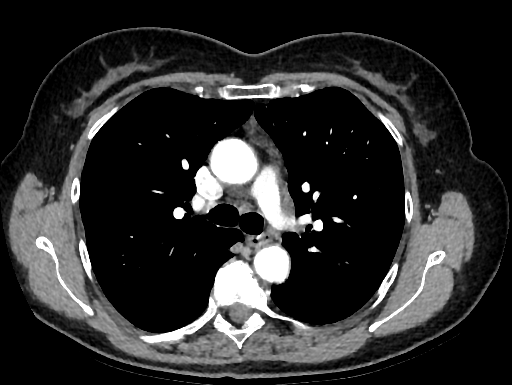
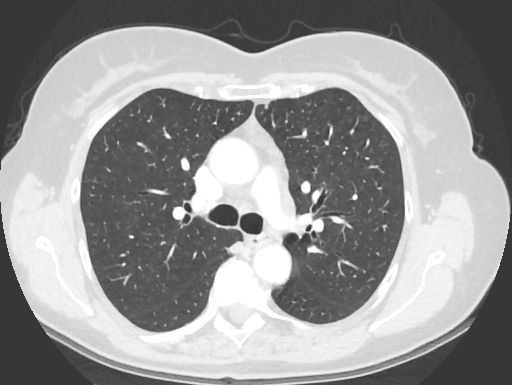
Thoracic CT, contrast-enhanced, transverse slice, shown in a soft-tissue window and a lung window.
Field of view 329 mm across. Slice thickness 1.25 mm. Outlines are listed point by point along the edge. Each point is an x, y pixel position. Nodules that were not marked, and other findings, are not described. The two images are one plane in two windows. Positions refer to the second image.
{"findings": "There is a solid lesion in the lung, measuring about 12 by 7 mm.", "position": "Its outline runs through 242,241 237,241 231,247 226,248 228,253 232,255 238,252 241,248.", "impression": "12 mm solid lesion in the lung."}